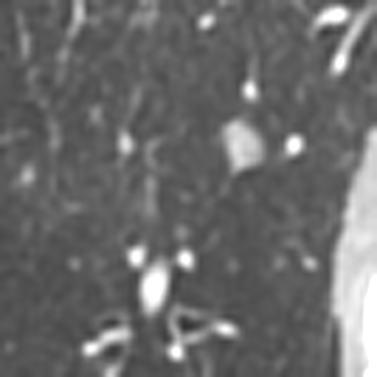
Thoracic CT, targeted axial slice, lung window (level -600, width 1600 HU).
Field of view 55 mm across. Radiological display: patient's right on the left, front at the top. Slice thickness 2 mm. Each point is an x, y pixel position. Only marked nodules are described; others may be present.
{"findings": "Solid nodule in the lung, about 6 by 4 mm. It is larger on the slices above.", "position": "(244, 148)."}